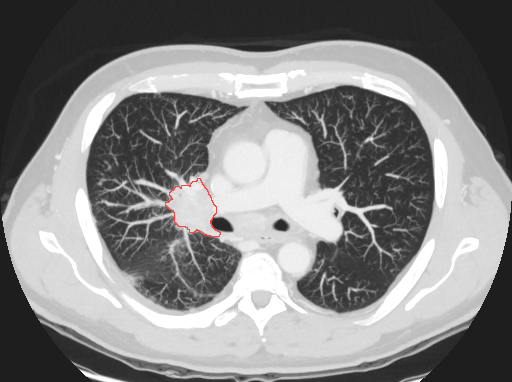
CT of the lungs with intravenous contrast, axial MIP over 9 mm, lung window.
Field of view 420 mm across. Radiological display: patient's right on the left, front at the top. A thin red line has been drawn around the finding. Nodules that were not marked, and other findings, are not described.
A lobulated or irregular solid lung mass is seen in the right lung; it measures about 53 x 40 mm on this projection.